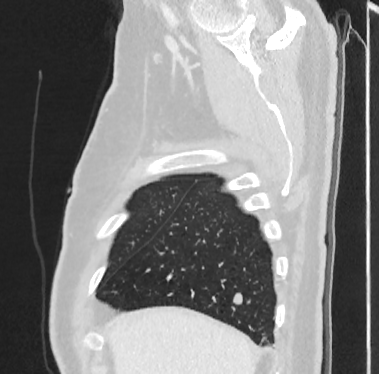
CT of the chest, contrast-enhanced, sagittal reformat, lung window.
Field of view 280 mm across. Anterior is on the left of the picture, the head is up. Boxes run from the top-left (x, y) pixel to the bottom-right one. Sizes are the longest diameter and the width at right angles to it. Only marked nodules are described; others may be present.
Solid nodule in the lower lobe, posteriorly, about 0.9 x 0.6 cm. It is of uniform soft-tissue density and hides the vessels within it. Position: (235, 293) to (242, 304).